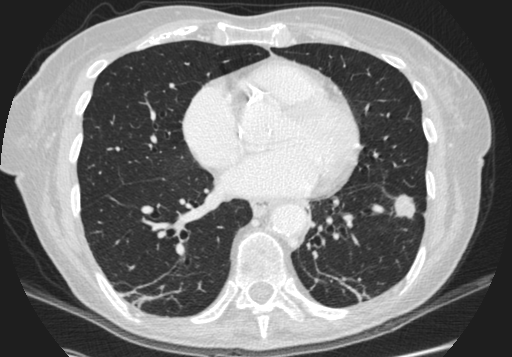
Chest CT, contrast-enhanced, axial image at the level of the lower lung zones, lung window (level -450, width 1500 HU).
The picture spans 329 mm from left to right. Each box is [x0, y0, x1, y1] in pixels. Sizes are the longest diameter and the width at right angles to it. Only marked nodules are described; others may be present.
A solid nodule is seen in the left lower lobe, peripheral; it measures about 15 by 11 mm on this slice. It is dense throughout, with no ground-glass part. Position: [397, 196, 414, 217].